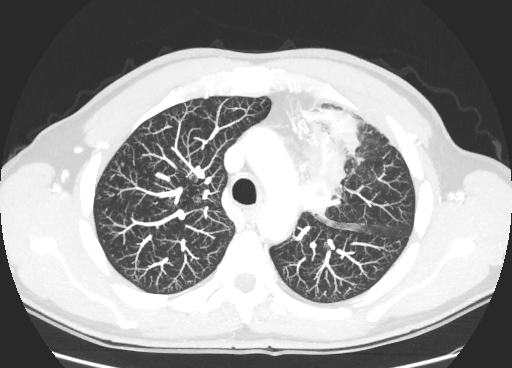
Thoracic CT with intravenous contrast, axial MIP over 11 mm, lung window.
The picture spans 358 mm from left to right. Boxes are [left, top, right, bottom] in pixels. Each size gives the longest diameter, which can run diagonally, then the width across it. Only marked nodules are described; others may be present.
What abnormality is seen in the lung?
Solid lung mass in the left lung, about 7.6 x 3.9 cm.
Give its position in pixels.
Its bounding box is [304, 109, 360, 217].